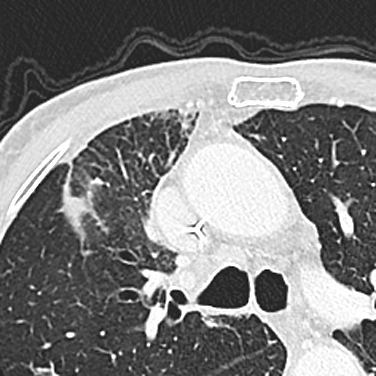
Chest CT, series of eight enlarged axial images, cranial to caudal, lung window.
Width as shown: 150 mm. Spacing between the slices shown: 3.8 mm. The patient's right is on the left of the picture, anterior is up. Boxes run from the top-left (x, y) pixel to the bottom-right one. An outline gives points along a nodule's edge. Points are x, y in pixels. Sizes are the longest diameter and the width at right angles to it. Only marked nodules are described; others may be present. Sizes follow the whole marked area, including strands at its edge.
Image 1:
This slice shows a solid mass of about 33 x 14 mm in the lung. It is larger on the slices below. Its outline runs through 72,161 65,181 62,210 81,242 87,235 79,225 89,213 97,216 92,210 93,198 89,191 79,198 72,195.
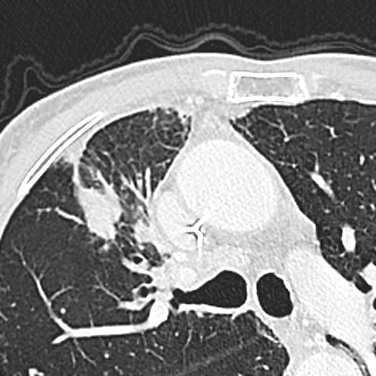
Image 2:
It measures about 41 x 17 mm in its largest part on this slice. On this slice it appears as two separate parts. It is larger on the slices below. Outline: 87,141 66,160 73,167 75,192 87,227 103,239 113,241 115,224 122,215 122,208 101,175 102,191 82,180 77,163.
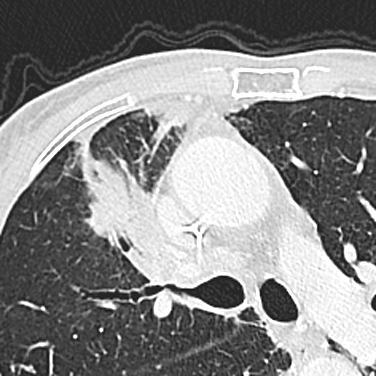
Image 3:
It measures about 74 x 54 mm on this slice. It is of uniform soft-tissue density and hides the vessels within it. Position: (75, 102) to (209, 281).
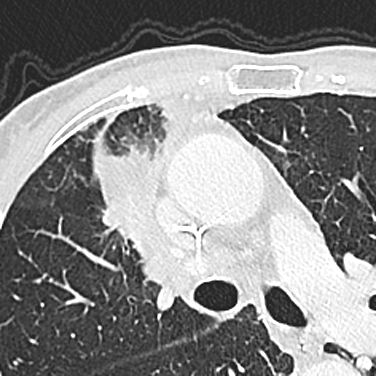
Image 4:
It measures about 75 x 38 mm on this slice. Its bounding box is (92, 100) to (190, 286).
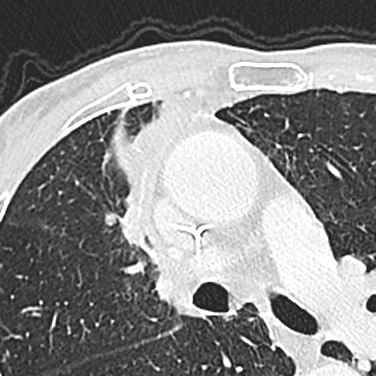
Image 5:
About 64 x 30 mm here. Outline: 193,96 163,99 158,118 135,135 119,126 115,147 131,189 121,228 130,243 142,243 166,146 192,115 207,109.
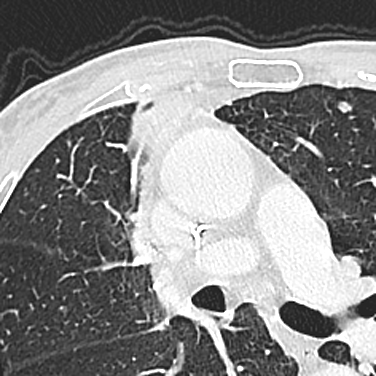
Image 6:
About 50 x 21 mm here. It is larger on the slices above. Its edge follows 192,96 156,102 132,117 129,143 138,158 143,151 150,155 142,167 142,211 147,211 152,201 158,151 196,103.
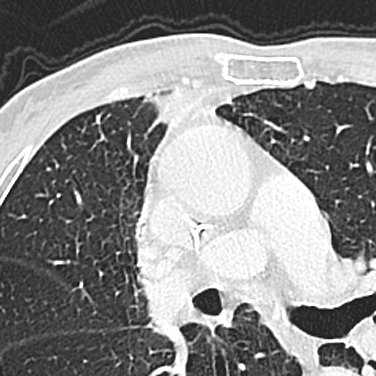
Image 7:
About 23 x 13 mm here. It is larger on the slices above. Location on the image: (144, 91) to (200, 125).
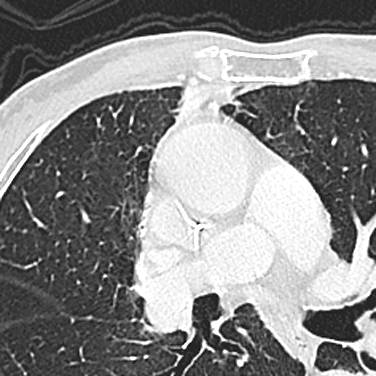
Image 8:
The mass measures about 30 x 12 mm here. This slice passes near its lower edge. Location on the image: (174, 83) to (240, 121).
Impression: Solid mass in the lung. It is 74 x 54 mm at its widest and spans 32 mm craniocaudally.